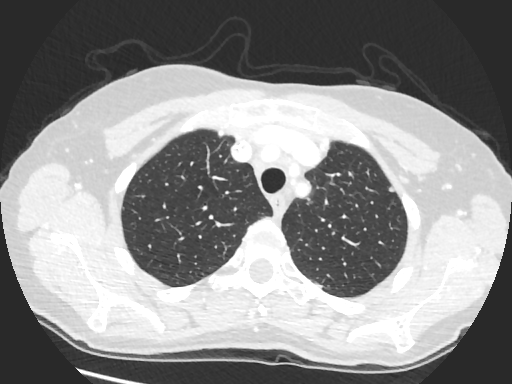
Chest CT with intravenous contrast, axial slice, lung window settings.
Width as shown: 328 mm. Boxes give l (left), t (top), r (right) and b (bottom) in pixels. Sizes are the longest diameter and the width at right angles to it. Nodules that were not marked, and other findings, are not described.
There is a nodule in the left upper lung, in contact with the chest wall pleura, measuring about 0.4 x 0.4 cm. It lies within l=389, t=187, r=395, b=192.